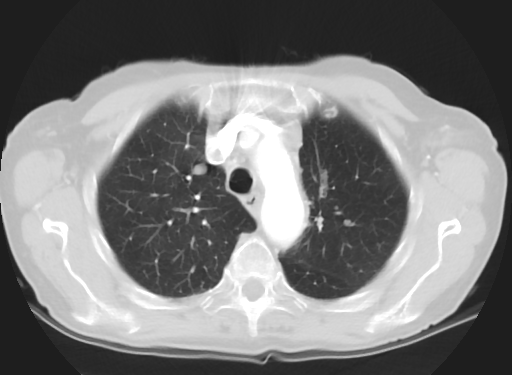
CT of the chest, contrast-enhanced, transverse slice, lung window (level -450, width 1500 HU).
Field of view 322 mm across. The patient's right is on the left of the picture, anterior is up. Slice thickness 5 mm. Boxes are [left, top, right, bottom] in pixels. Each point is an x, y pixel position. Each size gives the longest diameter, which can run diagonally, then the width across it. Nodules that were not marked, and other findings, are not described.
{"findings": "There are three pulmonary nodules on this slice. (1) 11 by 8 mm nodule in the right upper zone, within [192, 163, 207, 175]. (2) 3 mm nodule in the left upper zone, surrounded by aerated lung, at (336, 208). (3) Nodule, 5 mm, in the upper zone of the left lung, away from the chest wall, within [344, 220, 351, 225].", "impression": "Three pulmonary nodules in both lungs, the largest 11 mm on this slice."}